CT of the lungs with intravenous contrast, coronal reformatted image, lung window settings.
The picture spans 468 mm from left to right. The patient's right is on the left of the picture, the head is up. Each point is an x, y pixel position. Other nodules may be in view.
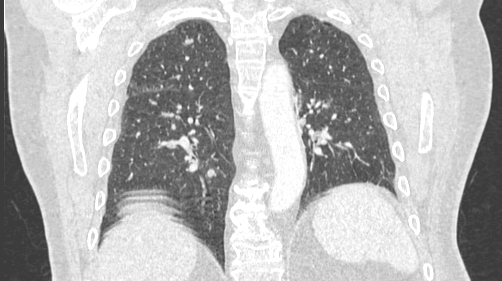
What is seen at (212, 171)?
Solid nodule in the right lower lobe, about 0.9 x 0.7 cm. It is dense throughout, with no ground-glass part.
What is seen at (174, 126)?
Nodule in the right mid lung, about 0.5 x 0.4 cm.